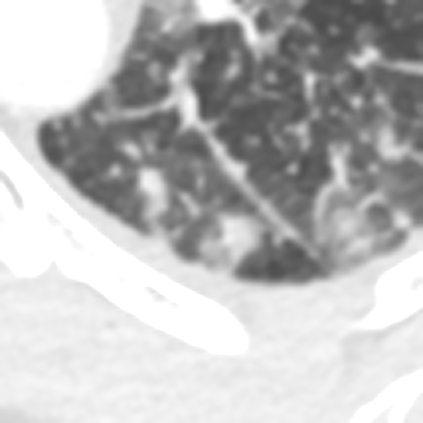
CT of the chest, magnified transverse slice, lung window (level -550, width 1400 HU).
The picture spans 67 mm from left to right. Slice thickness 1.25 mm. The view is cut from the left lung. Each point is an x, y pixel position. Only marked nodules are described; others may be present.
There are two pulmonary nodules on this slice. (1) Lesion, 7 by 4 mm, in the left lung, at (153, 184). (2) 9 by 7 mm lesion in the left lung, at (240, 236).